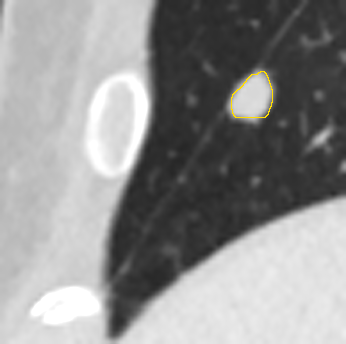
CT of the chest, sagittal reconstruction, magnified, lung window.
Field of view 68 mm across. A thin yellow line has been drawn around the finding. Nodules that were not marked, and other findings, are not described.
Description: This plane shows a solid nodule of about 10 by 7 mm in the lung.
Summary: 10 mm solid nodule in the lung.